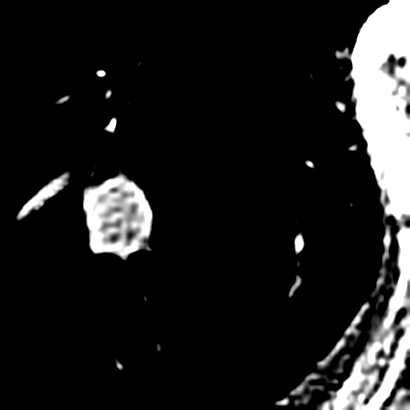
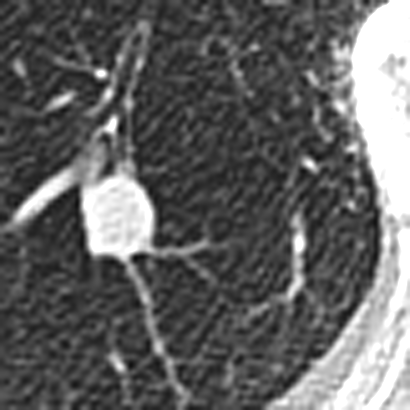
Chest CT, several views of one nodule.
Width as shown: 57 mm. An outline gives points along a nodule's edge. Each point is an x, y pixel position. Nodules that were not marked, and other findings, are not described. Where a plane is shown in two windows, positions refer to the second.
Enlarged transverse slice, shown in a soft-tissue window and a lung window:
There is a solid nodule in the lung, away from the chest wall, measuring about 1.2 x 1.0 cm. Outline: 100,177 81,196 92,251 133,257 150,240 156,221 124,178.
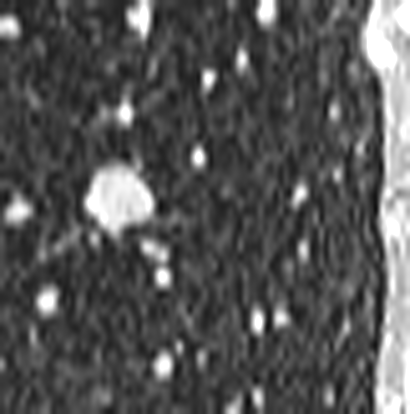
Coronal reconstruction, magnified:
A rounded solid nodule is seen in the lung; it measures about 1.0 x 0.9 cm on this plane. Its edge follows 97,174 90,207 99,223 121,233 154,212 138,172.
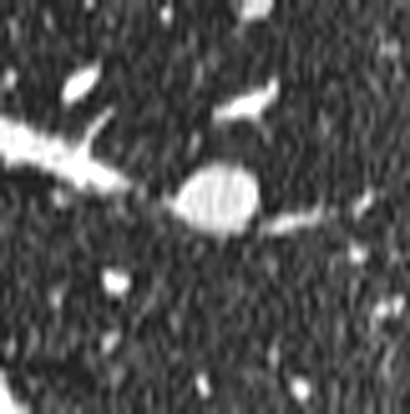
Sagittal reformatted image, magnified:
Solid nodule in the lung, about 1.2 x 0.9 cm. Outline: 253,171 200,172 184,189 179,212 197,233 229,232 255,206 259,180.
Summary: Solid nodule in the lung. It has a volume of about 490 mm³ and a craniocaudal extent of 9 mm.